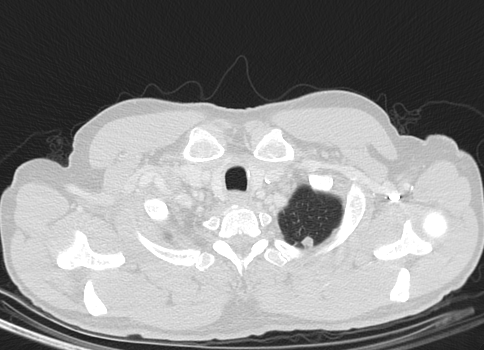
Chest CT with intravenous contrast, an overview slice, then enlarged views.
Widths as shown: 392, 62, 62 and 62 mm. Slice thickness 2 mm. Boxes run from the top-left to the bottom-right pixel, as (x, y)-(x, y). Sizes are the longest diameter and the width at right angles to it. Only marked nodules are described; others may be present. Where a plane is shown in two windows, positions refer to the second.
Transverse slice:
Solid nodule in the left upper lobe, posterior, against the costal pleura, about 11 x 10 mm. It lies within (301, 236)-(313, 246).
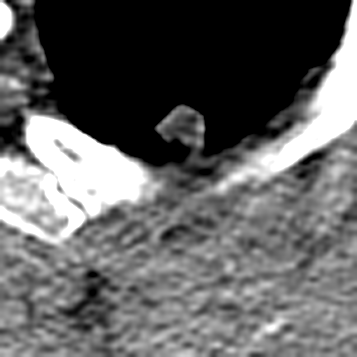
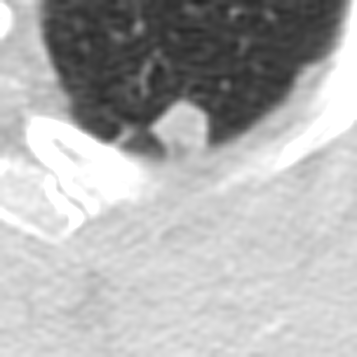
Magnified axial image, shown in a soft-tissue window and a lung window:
Solid nodule in the lung, in contact with the chest wall pleura, about 11 x 10 mm. It lies within (151, 99)-(210, 149).
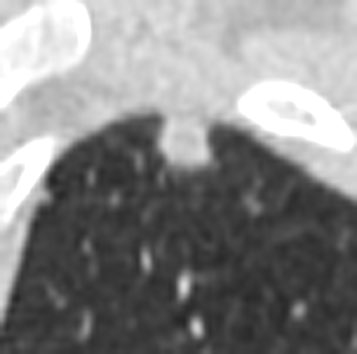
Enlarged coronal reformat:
A solid nodule is seen in the lung; it measures about 12 x 11 mm on this plane. It lies within (160, 110)-(215, 167).
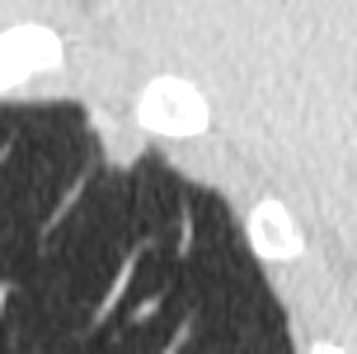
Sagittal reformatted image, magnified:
There is a solid nodule in the lung, measuring about 14 x 9 mm. Its bounding box is (89, 99)-(150, 167).
Conclusion: Solid nodule in the left upper lobe. It is 11 x 10 mm at its widest and spans 12 mm craniocaudally.